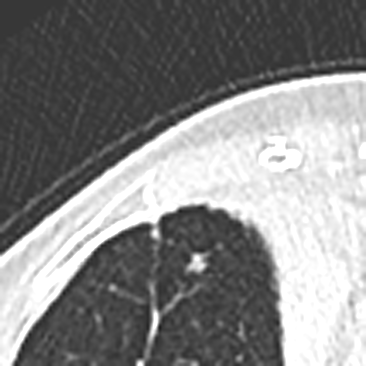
Thoracic CT, magnified axial slice, lung window.
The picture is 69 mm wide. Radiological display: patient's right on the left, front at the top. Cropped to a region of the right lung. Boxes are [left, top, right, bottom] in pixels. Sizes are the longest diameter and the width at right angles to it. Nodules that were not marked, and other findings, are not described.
- Findings: This slice shows a solid pulmonary nodule of about 4 mm in the right lung.
- Position: [188, 257, 204, 276].